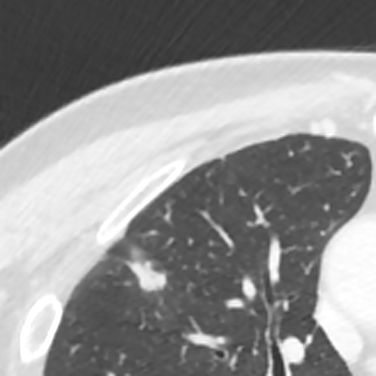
Thoracic CT, series of seven enlarged axial images, cranial to caudal, lung window (level -600, width 1500 HU).
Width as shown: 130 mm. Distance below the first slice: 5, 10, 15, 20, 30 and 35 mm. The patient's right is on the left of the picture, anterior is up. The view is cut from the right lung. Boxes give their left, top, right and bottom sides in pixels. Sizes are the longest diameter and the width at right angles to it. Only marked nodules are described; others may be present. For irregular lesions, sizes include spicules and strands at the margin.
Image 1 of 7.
Solid nodule in the right lung, about 14 by 10 mm. This slice passes near its upper edge. Position: left=131, top=261, right=165, bottom=290.
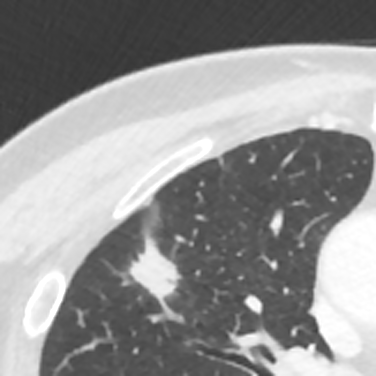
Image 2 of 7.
There is a solid nodule in the right lung, measuring about 24 by 16 mm. Location on the image: left=131, top=235, right=183, bottom=299.
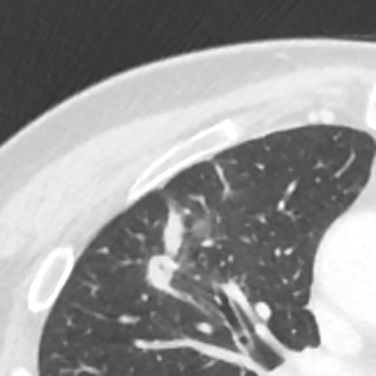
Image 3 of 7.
Irregular mass or group of merging nodules in the right lung, about 32 by 14 mm. Its bounding box is left=148, top=204, right=186, bottom=295.
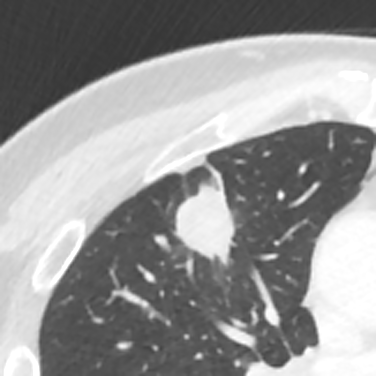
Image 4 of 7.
Solid mass in the right lung, about 31 by 20 mm. It is dense throughout, with no ground-glass part. It lies within left=178, top=180, right=234, bottom=264.
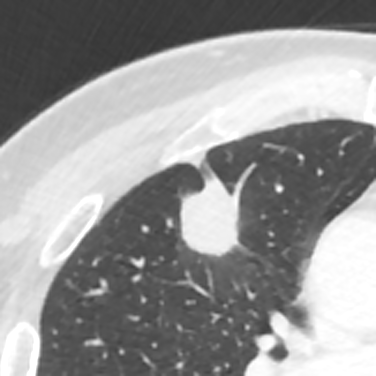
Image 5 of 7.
A solid nodule is seen in the right lung; it measures about 29 by 22 mm on this slice. Position: left=182, top=175, right=239, bottom=257.
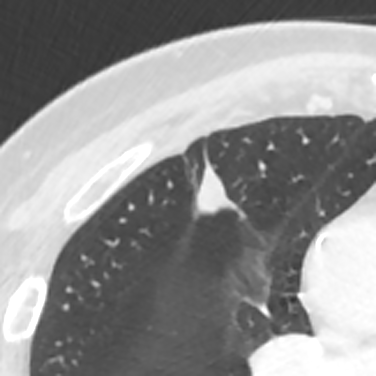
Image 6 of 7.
This slice shows a solid nodule of about 21 by 12 mm in the right lung. It is larger on the slices above. Position: left=198, top=158, right=238, bottom=216.
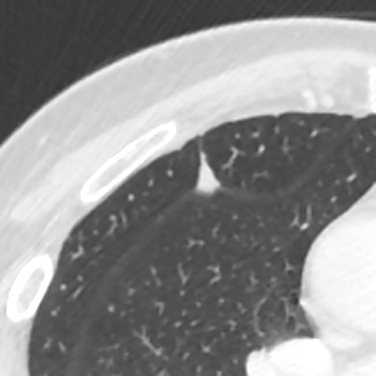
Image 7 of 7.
There is a solid nodule in the right lung, measuring about 16 by 9 mm. It is larger on the slices above. It lies within left=196, top=151, right=220, bottom=195.
IMPRESSION: Solid mass in the right lung, up to 32 mm on these images.